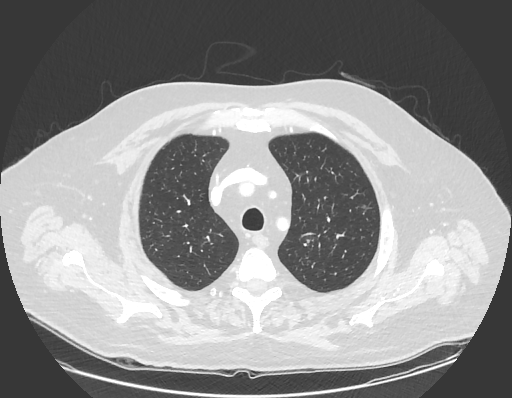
CT of the chest, axial slice, lung window.
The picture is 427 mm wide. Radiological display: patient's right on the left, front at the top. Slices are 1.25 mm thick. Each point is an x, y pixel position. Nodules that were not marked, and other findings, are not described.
This slice shows a nodule of about 5 x 3 mm in the left upper lung. Position: (365, 206).